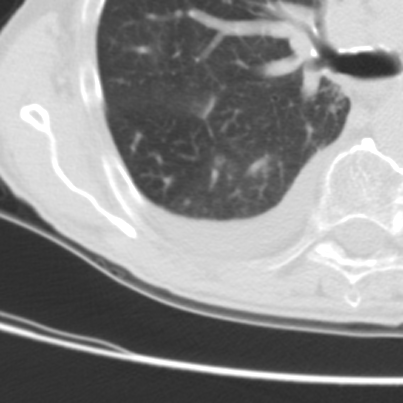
CT of the chest, four magnified axial slices from top to bottom, lung window (level -500, width 1500 HU).
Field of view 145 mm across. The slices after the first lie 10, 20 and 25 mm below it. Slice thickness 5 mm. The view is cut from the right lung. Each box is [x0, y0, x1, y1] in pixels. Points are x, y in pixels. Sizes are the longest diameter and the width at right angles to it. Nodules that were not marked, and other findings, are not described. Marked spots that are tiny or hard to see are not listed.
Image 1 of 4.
Two nodules are seen on this slice. (1) 0.3 x 0.2 cm nodule in the right lung, within [182, 199, 190, 206]. (2) Lesion, 0.4 x 0.4 cm, in the right lung, within [216, 154, 226, 164].
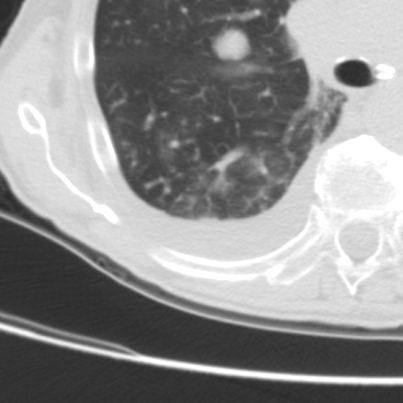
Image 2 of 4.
Two nodules are seen on this slice. (1) Lesion, 0.8 x 0.6 cm, in the right lung, within [210, 174, 231, 194]. (2) Solid nodule, 1.4 x 1.3 cm, in the right lung, away from the chest wall, within [212, 29, 249, 61].
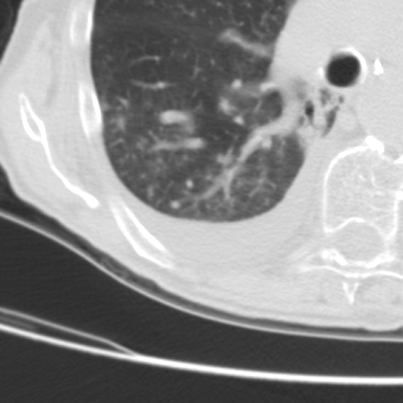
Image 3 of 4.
There are eight pulmonary nodules on this slice. (1) 0.4 x 0.4 cm nodule in the right lung, in contact with the chest wall pleura, within [100, 100, 109, 112]. (2) Nodule, 0.3 x 0.2 cm, in the right lung, peripheral, at (121, 123). (3) Nodule, 0.4 x 0.4 cm, in the right lung, subpleural, within [171, 200, 180, 209]. (4) 0.3 x 0.3 cm nodule in the right lung, close to the pleura, within [186, 181, 193, 189]. (5) 0.6 x 0.4 cm lesion in the right lung, within [215, 173, 229, 184]. (6) Nodule, 0.7 x 0.6 cm, in the right lung, away from the chest wall, within [215, 96, 234, 113]. (7) 0.5 x 0.4 cm lesion in the right lung, within [218, 154, 229, 166]. (8) 0.5 x 0.4 cm nodule, within [262, 137, 272, 150].
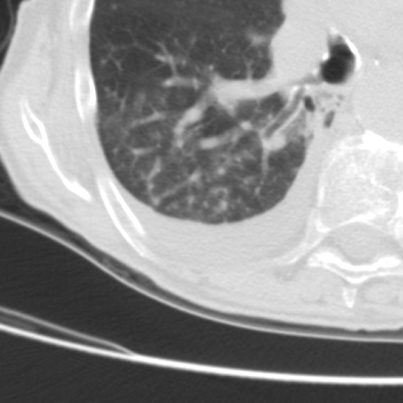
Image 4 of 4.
At least eight nodules are seen on this slice. (1) Irregular nodule or cluster of touching nodules, 0.2 x 0.2 cm, in the right lung, peripheral, at (150, 185). (2) Nodule, 0.4 x 0.3 cm, in the right lung, against the costal pleura, within [151, 196, 161, 206]. (3) 0.3 x 0.3 cm nodule in the right lung, close to the pleura, within [185, 198, 193, 203]. (4) Nodule, 0.4 x 0.3 cm, in the right lung, subpleural, within [216, 201, 226, 211]. (5) 0.4 x 0.3 cm lesion in the right lung, within [218, 165, 226, 176]. (6) 0.3 x 0.2 cm nodule in the right lung, close to the pleura, within [221, 190, 228, 196]. (7) Nodule, 0.4 x 0.3 cm, in the right lung, surrounded by aerated lung, within [242, 124, 254, 130]. (8) 0.6 x 0.5 cm nodule, within [270, 136, 285, 150].
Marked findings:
Multiple pulmonary nodules.